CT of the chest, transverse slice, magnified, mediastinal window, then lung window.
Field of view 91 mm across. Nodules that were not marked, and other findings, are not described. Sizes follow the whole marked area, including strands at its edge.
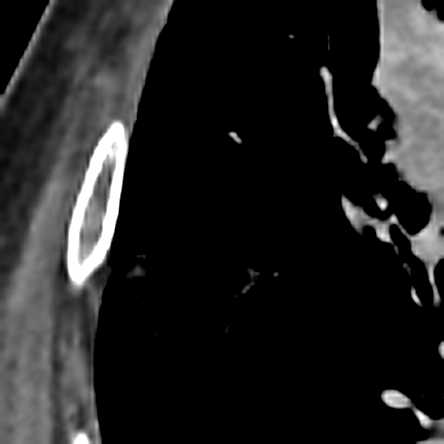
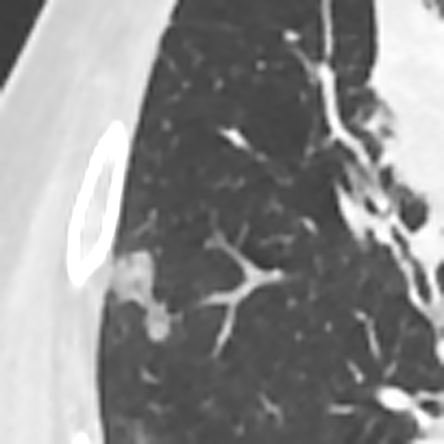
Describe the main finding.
Irregular nodule or cluster of touching nodules in the lung, about 19 by 10 mm.